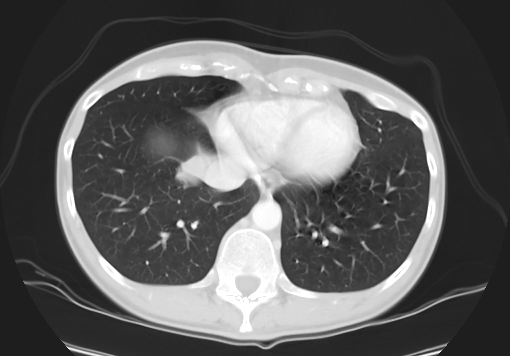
Chest CT, axial slice at the level of the lower lung zones, lung window settings.
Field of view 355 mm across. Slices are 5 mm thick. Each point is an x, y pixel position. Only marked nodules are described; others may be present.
Findings: There is a solid nodule in the right lower lung, measuring about 2.8 x 1.9 cm. Location on the image: (191, 173).